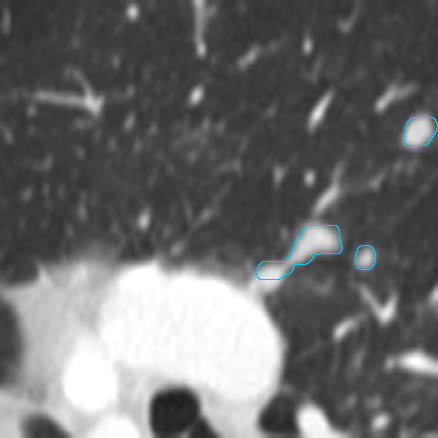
Thoracic CT, magnified sagittal reconstruction, lung window (level -450, width 1500 HU).
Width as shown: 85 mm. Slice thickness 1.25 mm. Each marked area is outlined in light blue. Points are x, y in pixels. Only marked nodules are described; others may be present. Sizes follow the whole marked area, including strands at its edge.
On this image: This plane shows at least three nodules. (1) 18 x 7 mm cluster of touching nodules or irregular nodule, at (315, 239). (2) Nodule, 4 mm, at (365, 257). (3) Nodule, 7 x 5 mm, at (419, 131).
Conclusion: Multiple pulmonary nodules, up to 18 mm here.